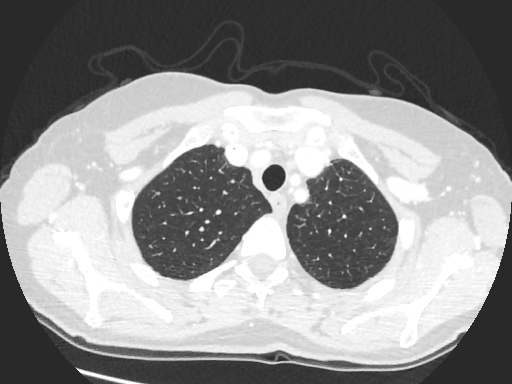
CT of the lungs, axial slice, lung window settings.
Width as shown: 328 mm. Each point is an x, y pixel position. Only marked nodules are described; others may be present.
This slice shows a nodule of about 0.4 x 0.4 cm in the right upper lung, away from the chest wall. Position: (202, 229).